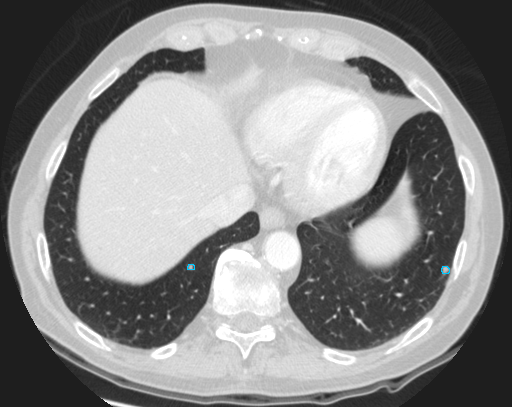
Chest CT, axial image, lung window settings.
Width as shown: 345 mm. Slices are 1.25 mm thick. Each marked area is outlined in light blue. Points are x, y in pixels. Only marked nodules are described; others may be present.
Description: Two nodules are seen on this slice. (1) Nodule, 4 mm, in the right basal lung, posterior, at (190, 266). (2) Nodule, 5 mm, in the left basal zone, posteriorly, at (445, 270).
Summary: Multiple pulmonary nodules in both lungs, up to 5 mm here.